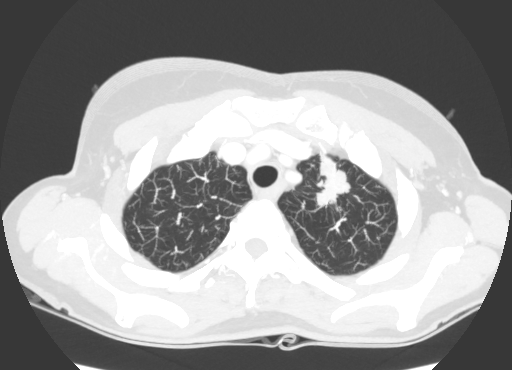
CT of the lungs, axial maximum intensity projection, 9 mm slab, lung window settings.
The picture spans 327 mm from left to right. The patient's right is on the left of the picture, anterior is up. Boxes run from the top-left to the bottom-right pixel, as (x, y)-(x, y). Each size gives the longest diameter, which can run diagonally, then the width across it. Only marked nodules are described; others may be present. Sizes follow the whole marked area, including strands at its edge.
On this image: There is an irregular solid mass in the left upper lobe, measuring about 3.6 x 2.2 cm. Its bounding box is (317, 152)-(350, 208).
Summary: Solid mass in the left upper lobe, 3.6 cm.